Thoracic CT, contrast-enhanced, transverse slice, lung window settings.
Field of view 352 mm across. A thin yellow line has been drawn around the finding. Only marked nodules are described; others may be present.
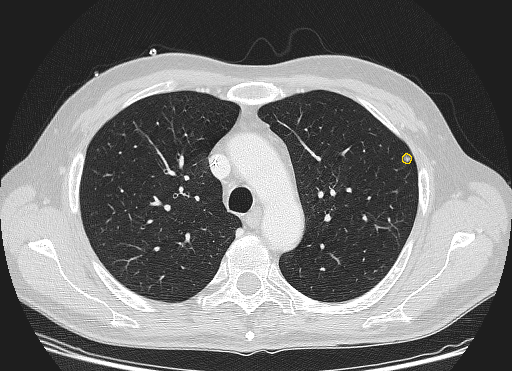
There is a solid nodule in the left upper lung, measuring about 6 mm.